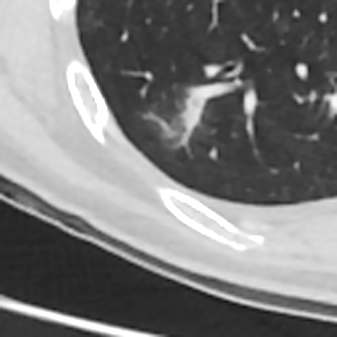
Thoracic CT, targeted transverse slice, lung window.
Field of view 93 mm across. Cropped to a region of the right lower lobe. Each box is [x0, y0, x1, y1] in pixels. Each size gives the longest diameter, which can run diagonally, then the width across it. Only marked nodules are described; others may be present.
Description: There is a solid nodule in the right lower lobe, measuring about 7 x 5 mm. Its bounding box is [183, 101, 201, 124].